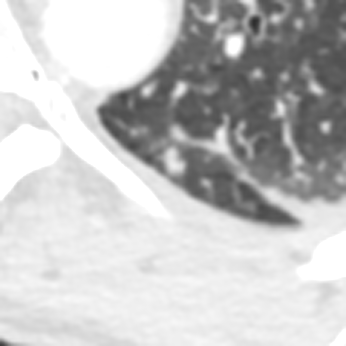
Chest CT, targeted axial slice, lung window (level -550, width 1400 HU).
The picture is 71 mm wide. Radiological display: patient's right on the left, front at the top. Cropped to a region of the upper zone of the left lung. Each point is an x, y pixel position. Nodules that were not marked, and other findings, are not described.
On this image: A solid nodule is seen in the left upper lung; it measures about 6 by 4 mm on this slice. Position: (175, 166).
Conclusion: Left upper lung: solid nodule, 6 mm.